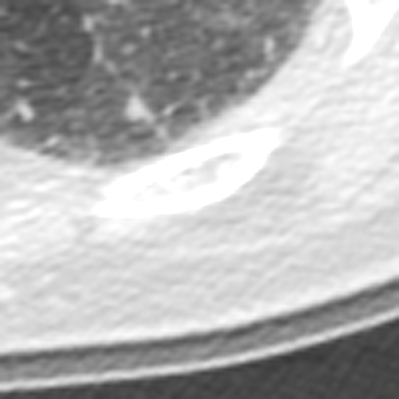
CT of the chest, transverse slice, magnified, lung window.
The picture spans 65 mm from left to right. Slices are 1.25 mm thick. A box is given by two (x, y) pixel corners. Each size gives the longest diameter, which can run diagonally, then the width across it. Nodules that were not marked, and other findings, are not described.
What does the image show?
This slice shows a nodule of about 5 mm in the lung, peripheral.
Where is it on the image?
Position: (126, 98)-(154, 125).